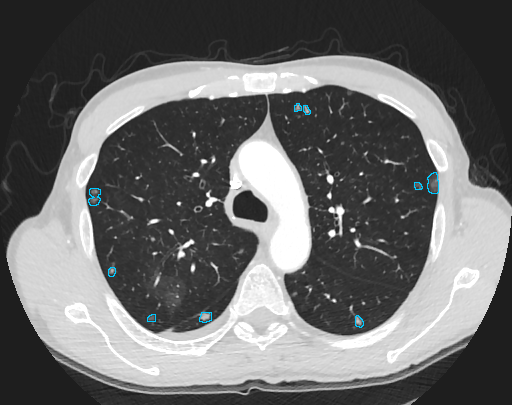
Thoracic CT, transverse slice, lung window settings.
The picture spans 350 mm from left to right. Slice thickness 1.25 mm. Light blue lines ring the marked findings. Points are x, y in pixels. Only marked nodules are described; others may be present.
- Findings: This slice shows at least nine nodules. (1) 11 by 8 mm cluster of touching nodules or irregular nodule in the right upper zone, at (94, 192). (2) Pulmonary nodule, 6 by 4 mm, in the right upper zone, posterior, at (111, 272). (3) Pulmonary nodule, 5 mm, in the right upper lung, posteriorly, peripheral, at (152, 318). (4) Pulmonary nodule, 9 by 7 mm, in the upper zone of the right lung, posterior, subpleural, at (205, 317). (5) Pulmonary nodule, 5 mm, in the upper zone of the left lung, anteriorly, at (297, 107). (6) 6 by 3 mm pulmonary nodule in the upper zone of the left lung, anterior, at (306, 110). (7) 7 by 4 mm pulmonary nodule in the left upper zone, posterior, peripheral, at (359, 322). (8) Pulmonary nodule, 5 mm, in the left upper lung, at (417, 185). (9) 14 by 8 mm pulmonary nodule in the left upper zone, abutting the pleura, at (433, 184).
- Impression: Multiple pulmonary nodules in both lungs, up to 14 mm here.